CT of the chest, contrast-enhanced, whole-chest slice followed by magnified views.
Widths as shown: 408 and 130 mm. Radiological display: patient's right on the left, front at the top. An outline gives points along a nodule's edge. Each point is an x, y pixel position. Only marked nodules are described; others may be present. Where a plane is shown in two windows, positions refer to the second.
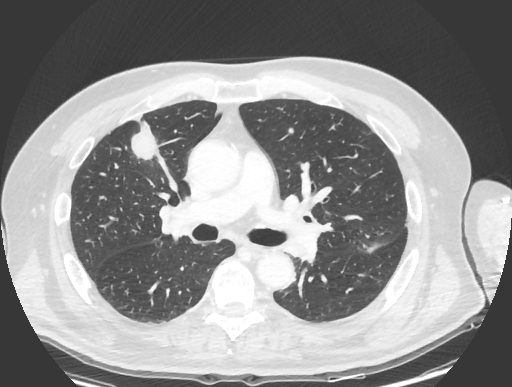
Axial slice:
There is a solid mass in the right lung, anteriorly, measuring about 33 by 21 mm. Its edge follows 142,120 140,121 139,131 132,136 131,146 134,154 138,159 148,161 154,157 156,152 156,142 148,123 146,121.
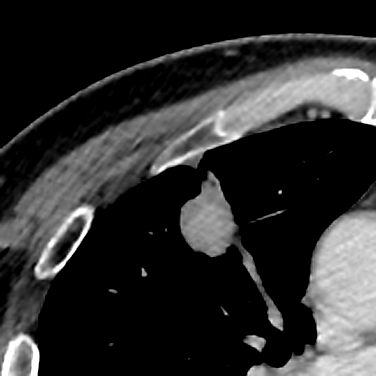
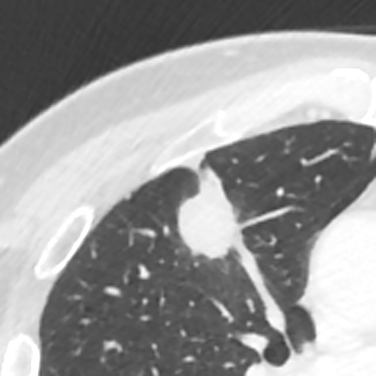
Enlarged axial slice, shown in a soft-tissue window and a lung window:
There is a solid mass in the right lung, measuring about 33 by 21 mm. On the soft-tissue window it remains visible, about 30 HU. Outline: 204,166 198,170 196,192 180,204 178,227 185,246 194,257 217,262 232,252 237,239 237,219 218,174 212,168.
Impression: Solid mass in the right lung, up to 33 mm on these images.